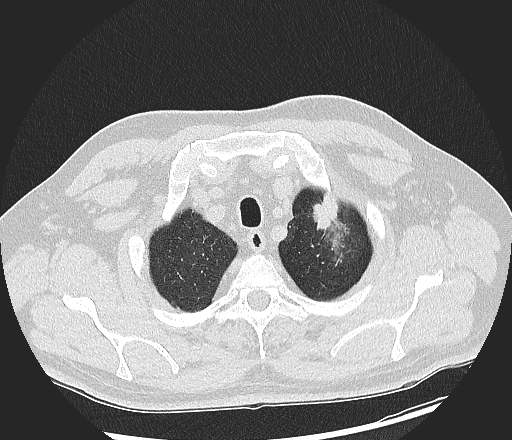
Thoracic CT, series of six axial images, cranial to caudal, lung window settings.
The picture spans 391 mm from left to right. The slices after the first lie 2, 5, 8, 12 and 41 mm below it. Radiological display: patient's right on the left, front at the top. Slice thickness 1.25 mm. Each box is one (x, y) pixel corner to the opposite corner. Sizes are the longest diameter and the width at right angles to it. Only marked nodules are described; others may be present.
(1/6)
This slice shows a solid nodule of about 2.8 x 2.0 cm in the left lung. It is dense throughout, with no ground-glass part. Position: (313, 193) to (337, 228).
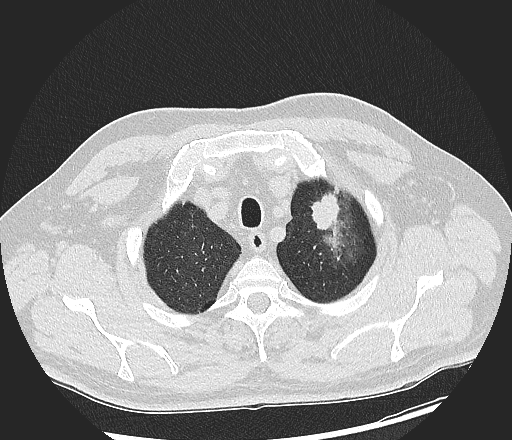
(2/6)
About 2.8 x 1.9 cm here. Location on the image: (313, 195) to (338, 229).
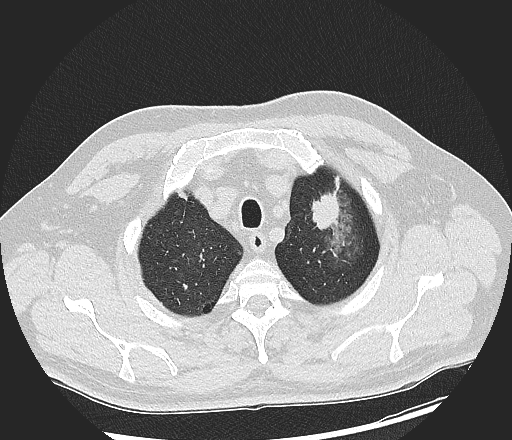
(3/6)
It measures about 2.7 x 2.0 cm on this slice. It is largest on this slice. Position: (313, 196) to (337, 228).
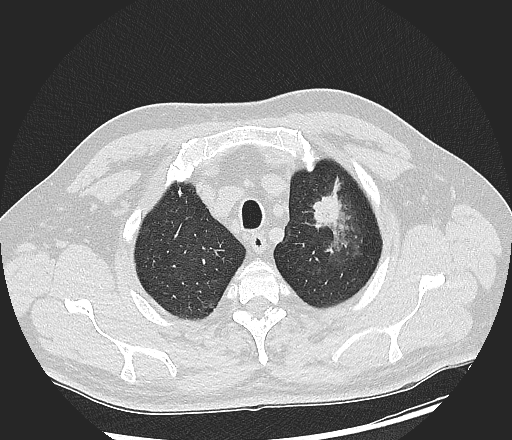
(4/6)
About 2.3 x 2.0 cm here. It lies within (314, 197) to (339, 223).
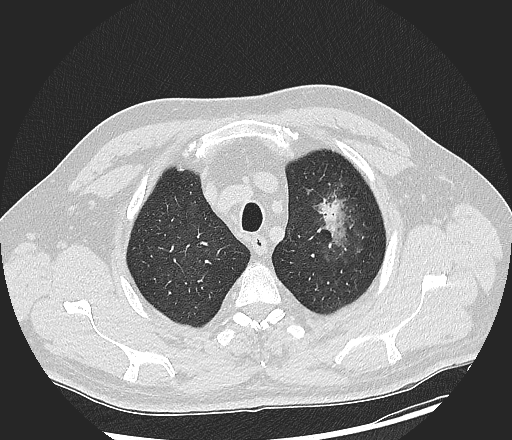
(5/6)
It measures about 1.9 x 1.7 cm on this slice. It lies within (322, 201) to (342, 224).
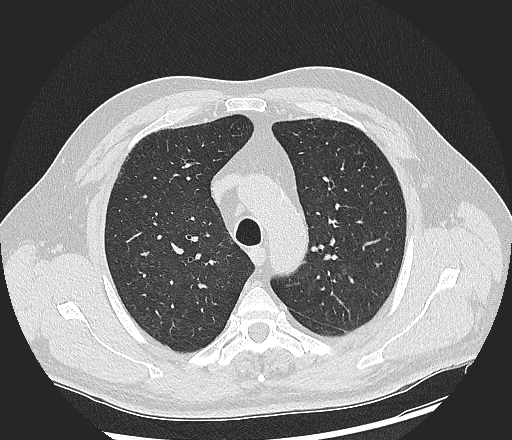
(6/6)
No marked nodule on this slice.
Impression: Solid nodule in the left lung, up to 2.8 cm on these images.